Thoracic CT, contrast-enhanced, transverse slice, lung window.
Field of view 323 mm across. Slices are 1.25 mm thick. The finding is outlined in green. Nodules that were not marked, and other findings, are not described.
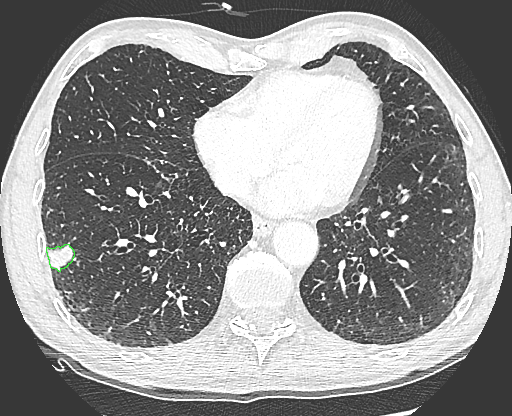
FINDINGS: Solid nodule in the lower zone of the right lung, in contact with the chest wall pleura, about 17 by 17 mm. It is dense throughout, with no ground-glass part.
IMPRESSION: Solid nodule in the lower zone of the right lung, 17 mm.